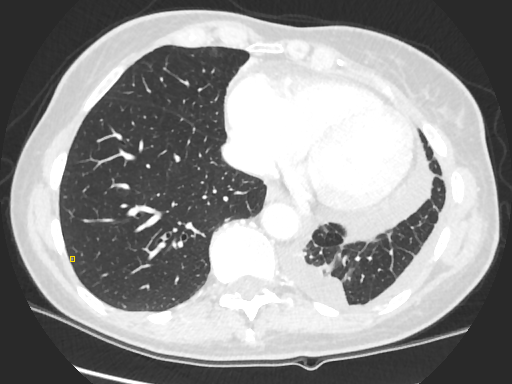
CT of the lungs, contrast-enhanced, axial slice, lung window settings.
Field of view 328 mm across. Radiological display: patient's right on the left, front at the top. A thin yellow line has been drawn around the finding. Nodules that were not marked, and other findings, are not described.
A lung nodule is seen in the lower zone of the right lung, posteriorly, against the costal pleura; it measures about 0.2 x 0.2 cm on this slice.